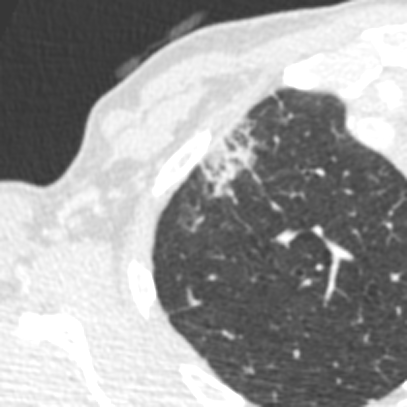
CT of the chest, series of seven magnified axial images, cranial to caudal, lung window.
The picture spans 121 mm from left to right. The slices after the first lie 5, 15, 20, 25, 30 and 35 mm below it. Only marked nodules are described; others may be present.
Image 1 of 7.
A solid mass is seen in the lung; it measures about 1.6 x 1.0 cm on this slice. This slice passes near its upper edge.
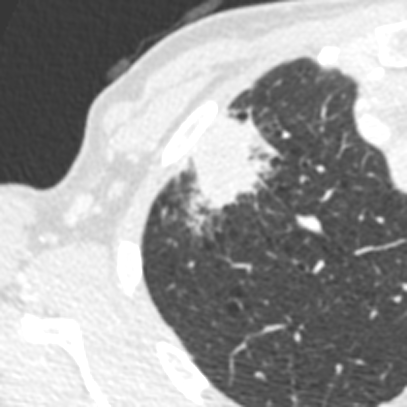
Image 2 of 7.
The mass measures about 2.9 x 2.0 cm here. It is larger on the slices below.
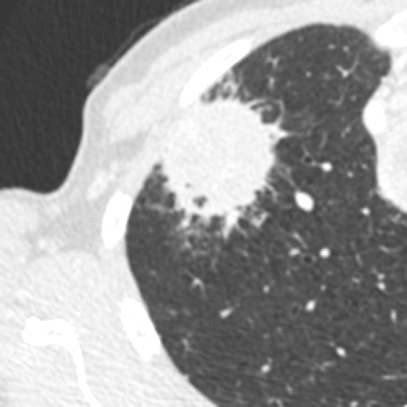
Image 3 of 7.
At this level it is about 4.0 x 3.4 cm. It is dense throughout, with no ground-glass part.
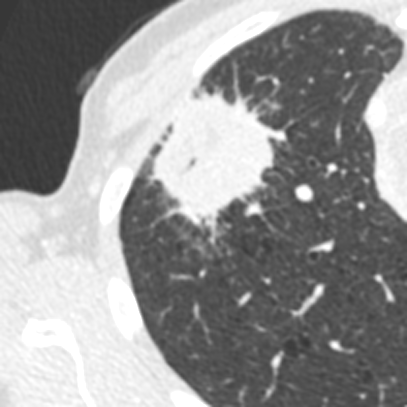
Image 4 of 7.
About 4.0 x 3.2 cm here.
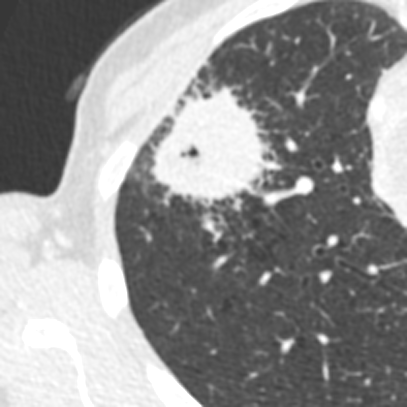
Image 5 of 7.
It measures about 3.5 x 3.3 cm on this slice.
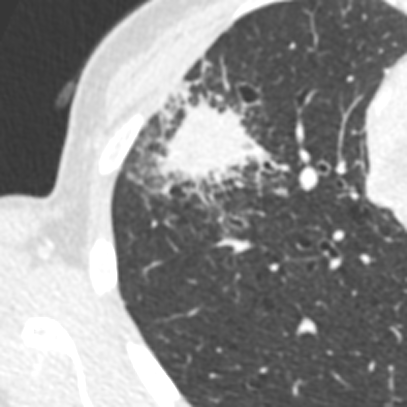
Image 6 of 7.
At this level it is about 3.2 x 2.6 cm.
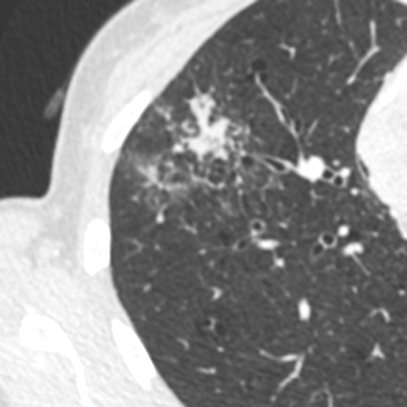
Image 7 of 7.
It measures about 1.5 x 1.2 cm on this slice. This slice passes near its lower edge.
Summary: Solid mass in the lung. It measures 4.0 x 3.2 cm on its widest slice and 38 mm from top to bottom, volume about 22 mL.